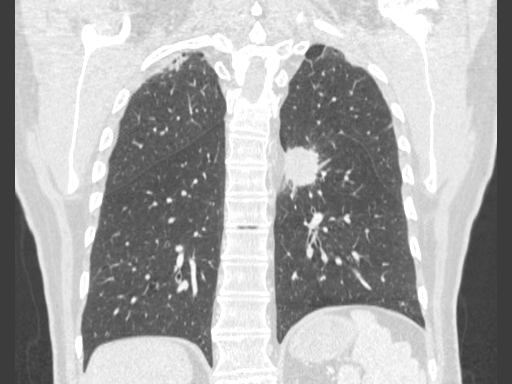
CT of the chest, contrast-enhanced, coronal reformat, lung window settings.
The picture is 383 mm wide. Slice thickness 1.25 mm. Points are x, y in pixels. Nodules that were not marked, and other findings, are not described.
On this image: Solid mass in the left mid zone, about 31 by 27 mm. It lies at (301, 164).
Impression: 31 mm solid mass in the left mid zone.